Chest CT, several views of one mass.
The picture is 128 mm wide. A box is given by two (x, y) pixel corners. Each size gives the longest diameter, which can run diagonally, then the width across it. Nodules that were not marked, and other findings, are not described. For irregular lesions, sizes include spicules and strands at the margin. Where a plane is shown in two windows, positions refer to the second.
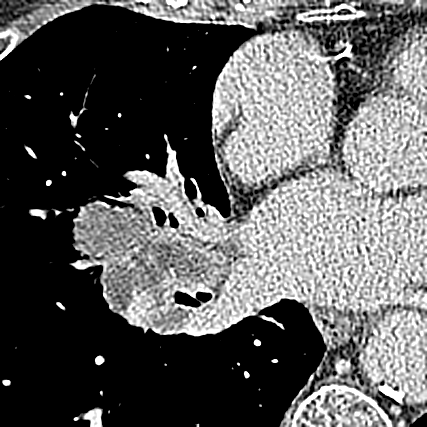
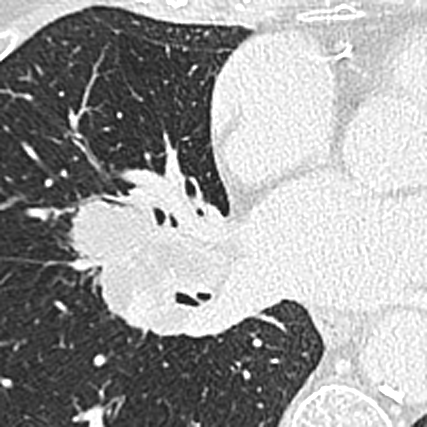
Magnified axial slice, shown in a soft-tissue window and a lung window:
This slice shows a solid mass of about 49 x 43 mm in the lung. A small air space lies inside it, an air bronchogram or a cavity. Position: (74, 181)-(235, 330).
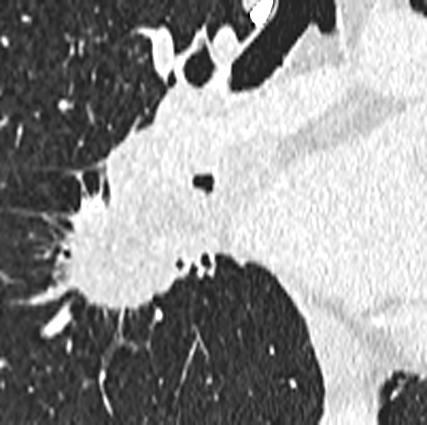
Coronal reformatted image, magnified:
This plane shows a group of merging nodules or irregular mass of about 74 x 48 mm in the lung. Location on the image: (56, 125)-(274, 311).
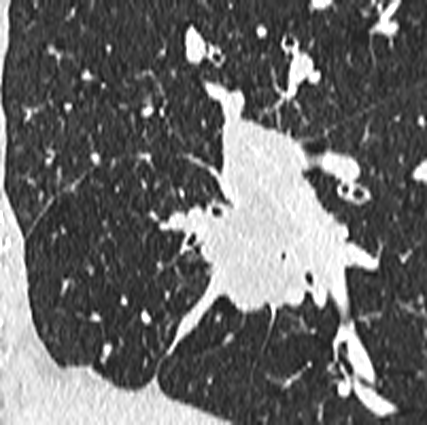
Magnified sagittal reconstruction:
There is a solid mass in the lung, measuring about 57 x 48 mm. Its bounding box is (190, 125)-(349, 311).
Summary: Solid mass in the lung, up to 74 mm on these images.